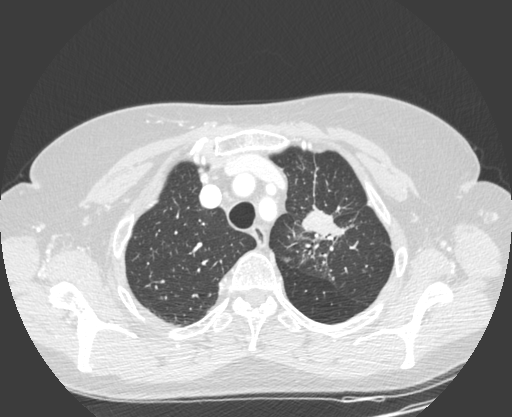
CT of the chest, contrast-enhanced, axial image through the upper lungs, lung window settings.
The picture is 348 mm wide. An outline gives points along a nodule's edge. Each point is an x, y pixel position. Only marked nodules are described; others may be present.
Solid mass in the left upper lobe, away from the chest wall, about 28 x 16 mm. Outline: 303,223 303,226 306,231 316,232 323,236 328,233 331,233 333,237 342,232 334,224 331,216 328,216 319,211 312,212 308,215.